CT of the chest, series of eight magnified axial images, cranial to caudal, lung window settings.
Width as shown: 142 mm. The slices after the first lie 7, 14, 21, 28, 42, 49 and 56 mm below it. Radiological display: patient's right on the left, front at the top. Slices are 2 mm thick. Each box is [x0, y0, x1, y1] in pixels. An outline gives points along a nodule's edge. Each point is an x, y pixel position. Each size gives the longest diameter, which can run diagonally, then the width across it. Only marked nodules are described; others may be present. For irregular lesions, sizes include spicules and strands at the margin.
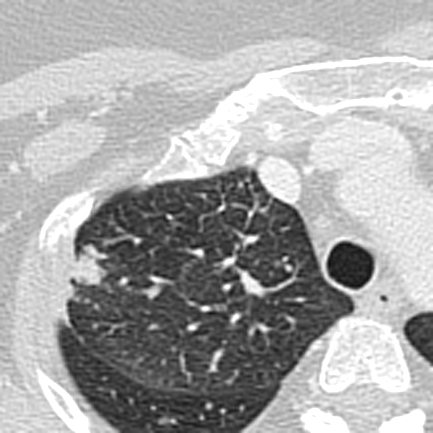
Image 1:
Irregular nodule or cluster of touching nodules in the lung, about 2.7 x 1.4 cm. Its bounding box is [63, 246, 106, 325].
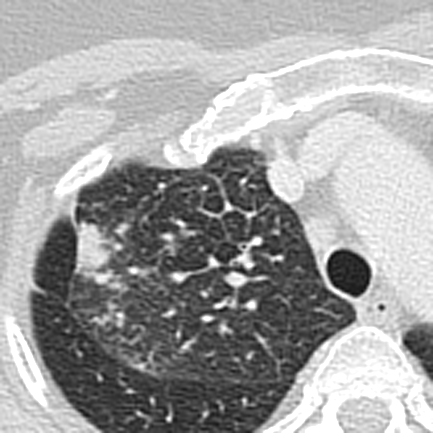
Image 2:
A cluster of touching nodules or irregular nodule is seen in the lung; it measures about 2.7 x 2.3 cm on this slice. It lies within [78, 224, 130, 292].
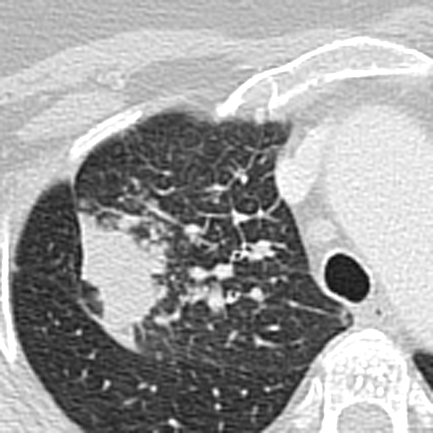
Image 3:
A solid mass is seen in the lung; it measures about 5.1 x 3.2 cm on this slice. Its bounding box is [79, 211, 170, 355].
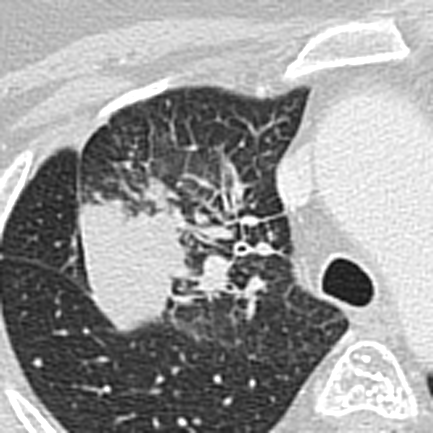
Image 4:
There are two pulmonary lesions on this slice. (1) Nodule, 0.4 x 0.2 cm, peripheral, within [34, 357, 41, 367]. (2) Solid mass, 5.4 x 4.0 cm, within [79, 175, 192, 337].
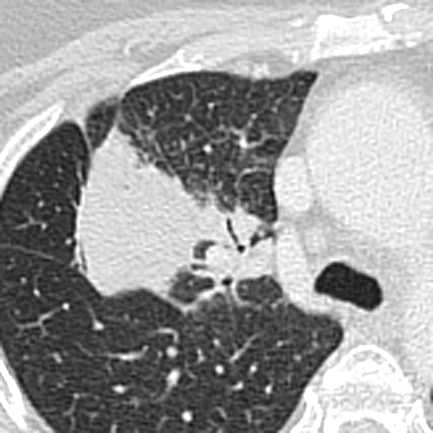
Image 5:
There is a solid mass in the lung, measuring about 6.0 x 4.9 cm. It is of uniform soft-tissue density and hides the vessels within it. It lies within [77, 128, 221, 302].
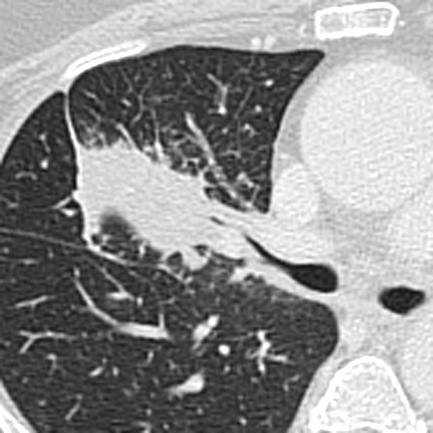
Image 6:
This slice shows a solid mass of about 5.8 x 3.9 cm in the lung. Location on the image: [71, 145, 218, 274].
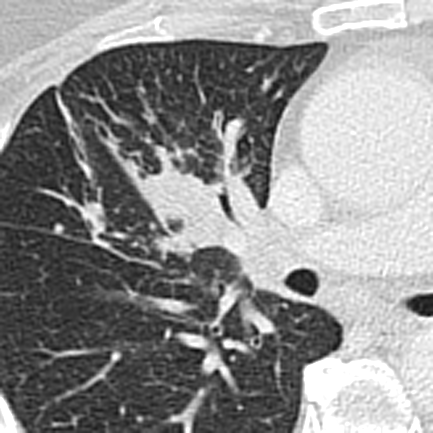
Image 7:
This slice shows a group of merging nodules or irregular mass of about 4.2 x 3.0 cm in the lung. It lies within [120, 149, 230, 258].
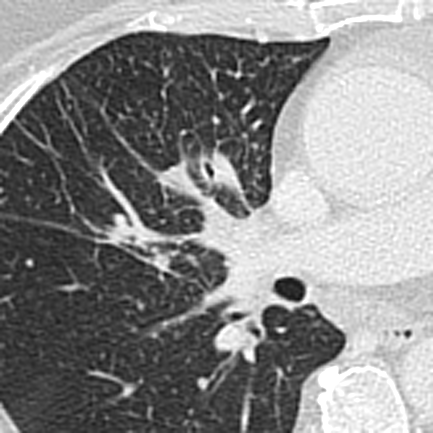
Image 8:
At least two lesions are seen on this slice. (1) Irregular mass or group of merging nodules, 3.3 x 1.7 cm, outline 183,159 169,167 161,180 201,213 201,227 188,242 220,252 231,231 231,217 221,212 207,188 192,183. (2) 0.4 x 0.4 cm nodule, surrounded by aerated lung, within [198, 378, 210, 390].
Summary: Multiple pulmonary lesions.